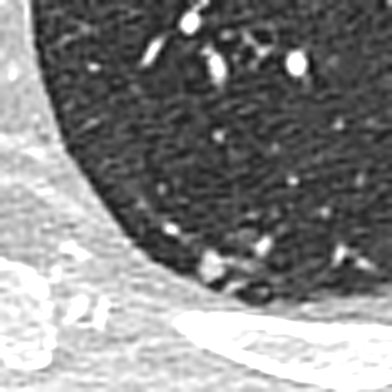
CT of the chest, series of four magnified axial images, cranial to caudal, lung window settings.
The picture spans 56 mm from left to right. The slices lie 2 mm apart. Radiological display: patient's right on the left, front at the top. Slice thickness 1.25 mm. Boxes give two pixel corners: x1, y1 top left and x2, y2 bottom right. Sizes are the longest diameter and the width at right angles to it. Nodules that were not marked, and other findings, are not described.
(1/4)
There is a solid nodule in the lung, measuring about 5 mm. Its bounding box is x1=203 y1=253 x2=227 y2=285.
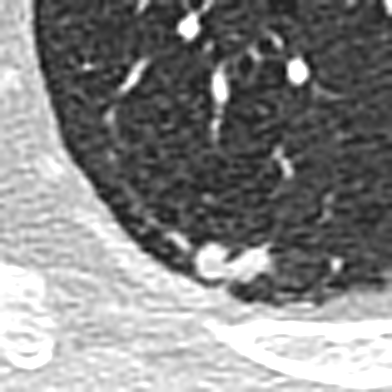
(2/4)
A solid nodule is seen in the lung, abutting the pleura; it measures about 11 x 6 mm on this slice. It is of uniform soft-tissue density and hides the vessels within it. Location on the image: x1=198 y1=248 x2=272 y2=286.
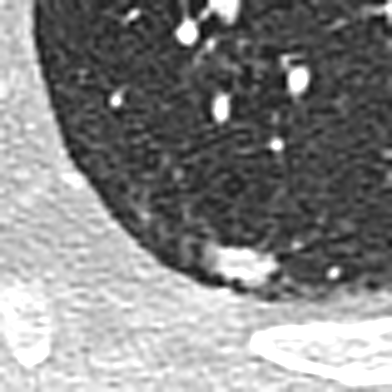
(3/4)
This slice shows a solid nodule of about 9 x 5 mm in the lung. Position: x1=218 y1=253 x2=277 y2=286.
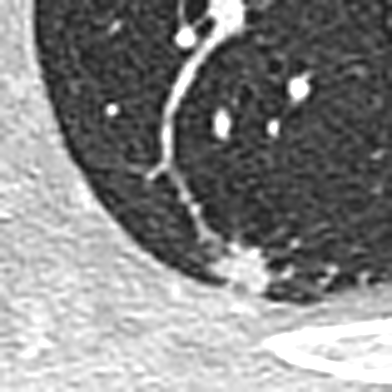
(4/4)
Solid nodule in the lung, about 9 x 6 mm. Position: x1=210 y1=253 x2=270 y2=296.
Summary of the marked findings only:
Solid nodule in the lung, up to 11 mm on these images.